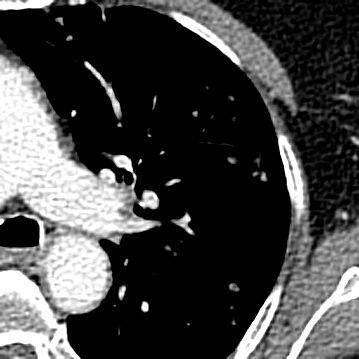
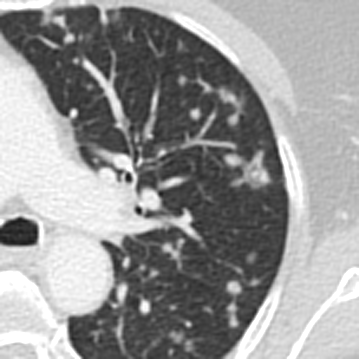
Chest CT, targeted axial image, mediastinal window, then lung window.
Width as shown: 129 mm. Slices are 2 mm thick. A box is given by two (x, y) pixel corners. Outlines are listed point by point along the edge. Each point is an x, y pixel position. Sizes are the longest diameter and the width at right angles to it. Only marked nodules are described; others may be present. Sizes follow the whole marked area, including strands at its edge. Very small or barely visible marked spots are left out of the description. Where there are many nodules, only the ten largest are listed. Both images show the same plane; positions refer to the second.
Findings: Numerous pulmonary nodules are seen on this slice. (1) 9 mm cluster of touching nodules or irregular nodule, against the costal pleura, outline (46, 12) (43, 27) (50, 23) (66, 27) (65, 17) (55, 17) (52, 20) (49, 17) (51, 13). (2) Nodule, 6 by 3 mm, within (102, 9)-(110, 25). (3) 11 by 10 mm cluster of touching nodules or irregular nodule, away from the chest wall, within (163, 239)-(187, 267). (4) Nodule, 6 mm, outline (185, 331) (180, 331) (178, 334) (171, 333) (170, 338) (180, 344) (186, 335). (5) Nodule, 5 mm, within (191, 110)-(202, 122). (6) Nodule, 8 by 4 mm, outline (217, 91) (225, 103) (235, 104) (233, 95) (223, 90). (7) Irregular nodule or cluster of touching nodules, 8 by 5 mm, within (228, 305)-(239, 327). (8) Nodule, 5 mm, within (229, 114)-(239, 126). (9) Solid nodule, 6 mm, within (227, 281)-(242, 297). (10) Irregular nodule or cluster of touching nodules, 20 by 17 mm, peripheral, outline (266, 152) (261, 151) (252, 160) (227, 154) (224, 160) (235, 168) (238, 164) (246, 172) (232, 185) (239, 188) (248, 181) (253, 190) (272, 183) (264, 169).
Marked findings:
Multiple pulmonary nodules, up to 20 mm here.